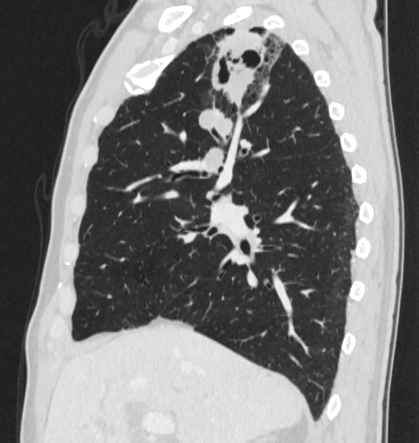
CT of the chest, contrast-enhanced, sagittal reformat, lung window.
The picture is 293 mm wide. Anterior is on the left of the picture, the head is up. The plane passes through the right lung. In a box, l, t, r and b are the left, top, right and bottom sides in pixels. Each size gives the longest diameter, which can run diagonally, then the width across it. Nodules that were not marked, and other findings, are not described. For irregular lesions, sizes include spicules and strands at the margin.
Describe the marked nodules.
There are two pulmonary lesions on this plane. (1) 25 x 15 mm solid pulmonary nodule in the right upper zone, within l=200, t=111, r=231, b=133. (2) 32 x 30 mm cavitating mass in the right apical lung, within l=213, t=61, r=253, b=101.